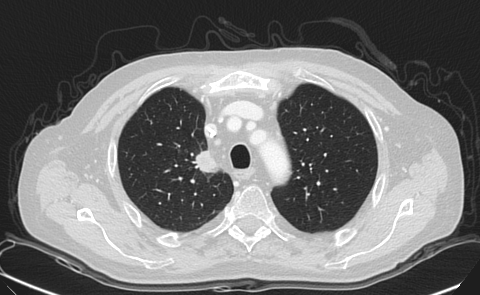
CT of the lungs, contrast-enhanced, five axial slices from top to bottom, lung window settings.
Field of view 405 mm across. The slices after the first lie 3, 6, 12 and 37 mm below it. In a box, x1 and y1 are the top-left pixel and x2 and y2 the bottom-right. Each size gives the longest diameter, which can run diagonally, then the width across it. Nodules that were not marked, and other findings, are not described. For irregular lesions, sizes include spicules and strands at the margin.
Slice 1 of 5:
There is a solid pulmonary nodule in the right upper lobe, against the mediastinum or hilum, measuring about 20 x 16 mm. It is dense throughout, with no ground-glass part. Its bounding box is x1=196 y1=149 x2=215 y2=171.
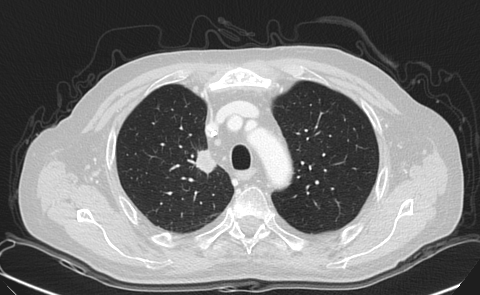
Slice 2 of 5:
At this level it is about 22 x 16 mm. This is its widest level. Location on the image: x1=197 y1=147 x2=215 y2=172.
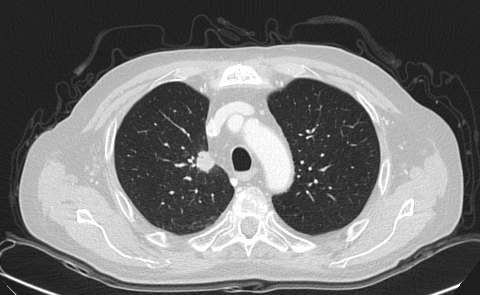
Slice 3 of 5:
At this level it is about 18 x 16 mm. Position: x1=197 y1=151 x2=215 y2=171.
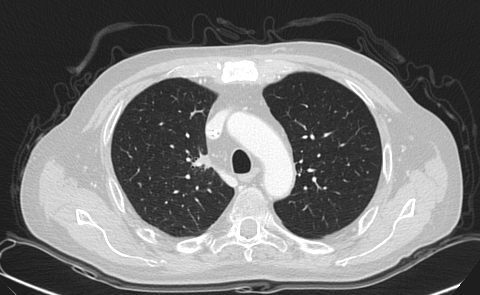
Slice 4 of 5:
It measures about 16 x 12 mm on this slice. Position: x1=193 y1=153 x2=211 y2=168.
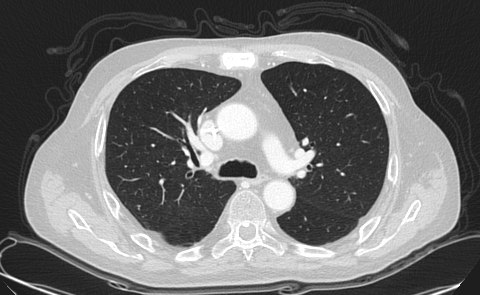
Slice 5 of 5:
No nodule is recorded at this level.
Summary: Solid pulmonary nodule in the right upper lobe, up to 22 mm on these images.